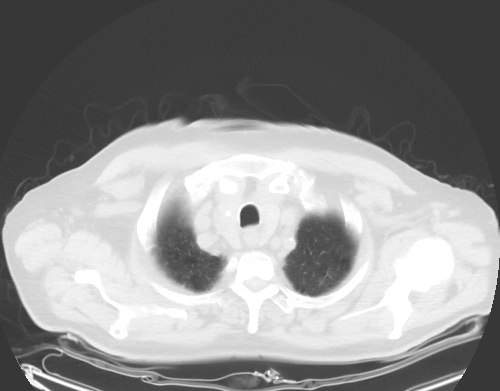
Chest CT, five axial slices from top to bottom, lung window settings.
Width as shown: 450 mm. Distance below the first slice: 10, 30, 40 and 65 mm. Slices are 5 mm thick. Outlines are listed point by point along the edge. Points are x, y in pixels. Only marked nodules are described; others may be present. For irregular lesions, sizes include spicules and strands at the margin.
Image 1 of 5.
No nodule is marked on this slice.
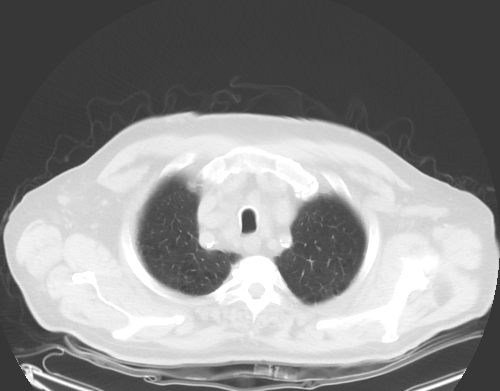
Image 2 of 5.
No nodule is recorded at this level.
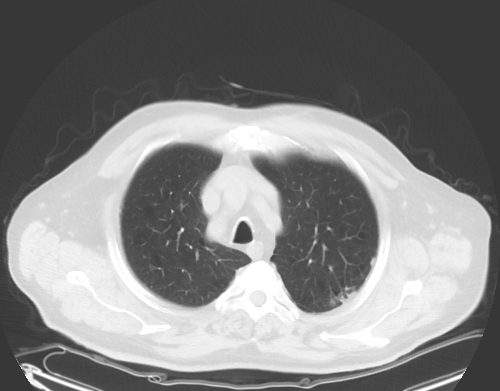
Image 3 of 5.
This slice shows two pulmonary nodules. (1) Mass, 18 by 12 mm, in the left upper zone, posterior, outline 355,291 348,294 347,291 351,289 346,287 345,292 343,294 340,293 336,297 340,302 343,302 355,293. (2) 7 by 3 mm solid nodule in the left upper lobe, against the costal pleura, at (373, 260).
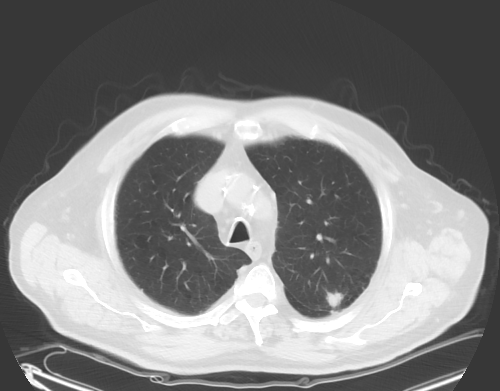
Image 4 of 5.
This slice shows a mass of about 22 by 16 mm in the left upper lung, posteriorly. Outline: 341,293 334,294 328,292 326,299 332,308 330,310 330,314 337,311 335,307 340,304 344,295.
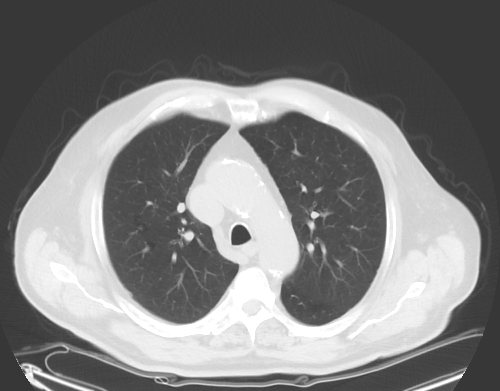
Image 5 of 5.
No nodule is recorded at this level.
Summary: These slices show two nodules in the left lung.